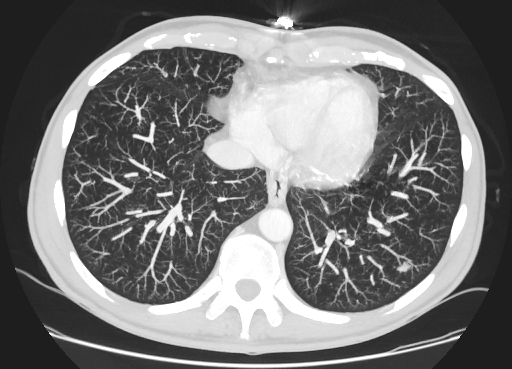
Thoracic CT with intravenous contrast, axial MIP over 11 mm, lung window.
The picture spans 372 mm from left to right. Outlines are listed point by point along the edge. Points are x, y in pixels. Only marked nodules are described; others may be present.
Description: This projection shows a nodule of about 12 by 9 mm in the left lower zone, posteriorly. Its outline runs through 411,263 408,261 404,261 400,266 397,267 397,270 400,273 408,272 412,267.
Conclusion: 12 mm nodule in the left lower zone.